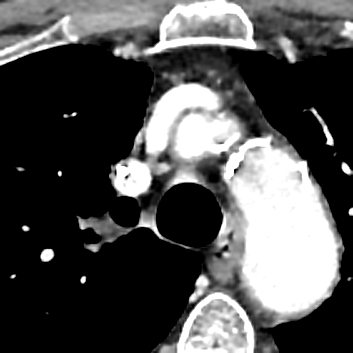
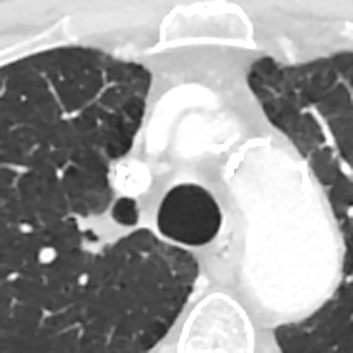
CT of the lungs, axial image, magnified, mediastinal window, then lung window.
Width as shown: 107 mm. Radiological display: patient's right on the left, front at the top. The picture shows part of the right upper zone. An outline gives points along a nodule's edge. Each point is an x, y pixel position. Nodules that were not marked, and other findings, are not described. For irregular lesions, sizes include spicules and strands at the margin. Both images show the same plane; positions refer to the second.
This slice shows a solid lung nodule of about 19 by 13 mm in the right upper lung. It is of uniform soft-tissue density and hides the vessels within it. Outline: 76,221 83,234 95,234 95,243 83,239 83,254 89,257 103,257 109,247 136,229 126,228 107,215 92,215.